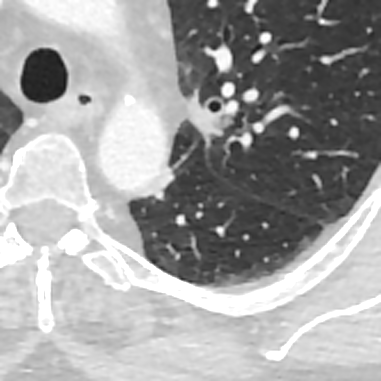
Thoracic CT, axial slice, magnified, lung window (level -450, width 1500 HU).
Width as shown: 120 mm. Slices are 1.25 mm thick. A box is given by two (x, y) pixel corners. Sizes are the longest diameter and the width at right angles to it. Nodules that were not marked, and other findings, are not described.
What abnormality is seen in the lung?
There is a solid nodule in the lung, measuring about 14 x 9 mm.
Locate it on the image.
Position: (187, 95)-(218, 134).